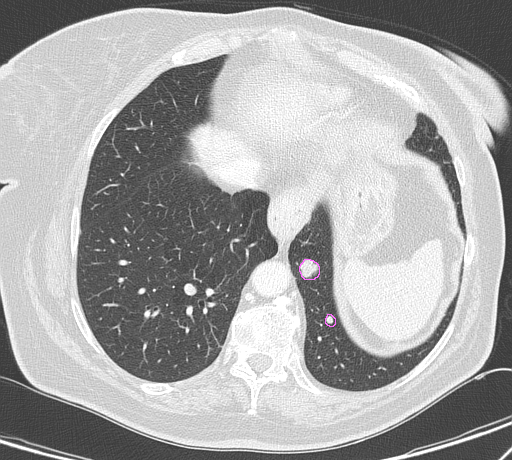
CT of the lungs, contrast-enhanced, axial slice, lung window.
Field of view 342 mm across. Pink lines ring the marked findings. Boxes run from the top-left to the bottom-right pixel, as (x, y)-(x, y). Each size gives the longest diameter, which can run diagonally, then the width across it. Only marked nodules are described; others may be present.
Findings: This slice shows two pulmonary nodules. (1) 14 x 12 mm solid nodule in the left basal zone, within (300, 260)-(318, 278). (2) Nodule, 7 mm, in the left basal lung, posteriorly, within (326, 315)-(334, 325).
Summary: Two pulmonary nodules in the left lung, the largest 14 mm on this slice.